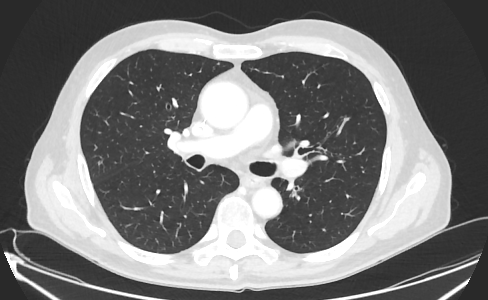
CT of the chest with intravenous contrast, axial slice, lung window.
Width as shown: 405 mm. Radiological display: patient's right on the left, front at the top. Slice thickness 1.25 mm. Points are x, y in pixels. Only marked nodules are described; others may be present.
Description: Pulmonary nodule in the right mid zone, anteriorly, about 0.3 x 0.2 cm. This slice passes near its upper edge. Location on the image: (219, 63).